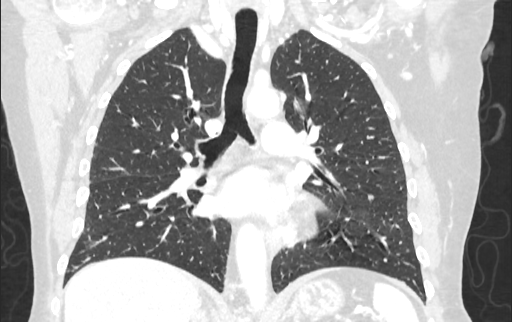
Chest CT, coronal reconstruction, lung window (level -550, width 1400 HU).
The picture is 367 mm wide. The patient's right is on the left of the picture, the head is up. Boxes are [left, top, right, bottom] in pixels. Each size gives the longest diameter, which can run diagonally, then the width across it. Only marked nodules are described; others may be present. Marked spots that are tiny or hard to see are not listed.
This plane shows a lesion of about 0.6 x 0.5 cm in the left lung. Position: [368, 194, 374, 202].